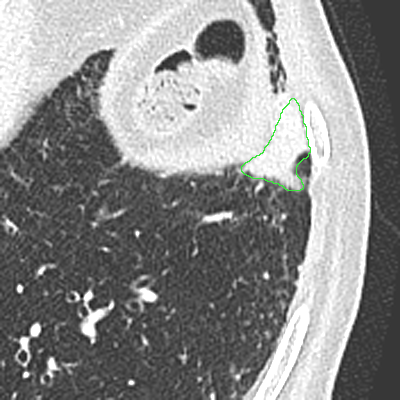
CT of the lungs, targeted axial slice, lung window (level -600, width 1500 HU).
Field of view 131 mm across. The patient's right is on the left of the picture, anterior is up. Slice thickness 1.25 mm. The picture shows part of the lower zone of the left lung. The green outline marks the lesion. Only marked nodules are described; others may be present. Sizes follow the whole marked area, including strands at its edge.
Description: Lobulated or irregular solid lung nodule in the left lower zone, about 29 x 22 mm.